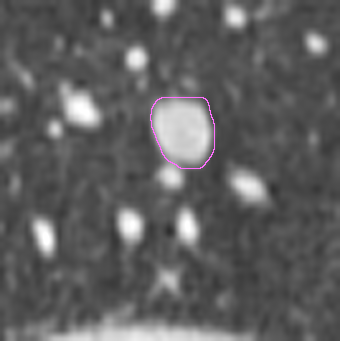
CT of the chest, magnified coronal reconstruction, lung window settings.
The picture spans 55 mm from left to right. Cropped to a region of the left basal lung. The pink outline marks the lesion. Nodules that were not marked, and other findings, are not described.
On this image: Solid nodule in the left basal lung, about 12 by 10 mm.
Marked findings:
Basal zone of the left lung: solid nodule, 12 mm.